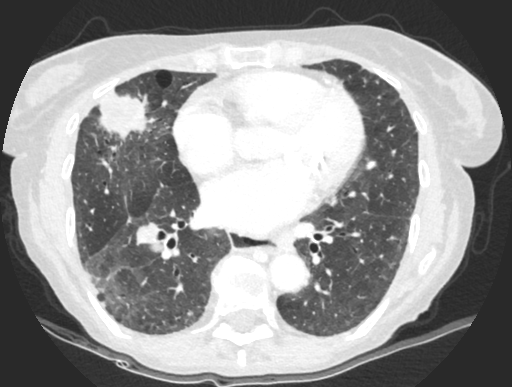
Thoracic CT, contrast-enhanced, axial slice, lung window (level -550, width 1400 HU).
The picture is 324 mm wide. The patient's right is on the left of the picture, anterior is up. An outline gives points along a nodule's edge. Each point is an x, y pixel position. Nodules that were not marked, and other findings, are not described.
- Findings: Solid mass in the right lung, anterior, in contact with the chest wall pleura, about 35 x 28 mm.
- Position: (98, 103) (102, 114) (100, 122) (109, 132) (116, 132) (124, 139) (132, 130) (145, 130) (148, 122) (143, 104) (138, 99) (119, 97) (113, 89).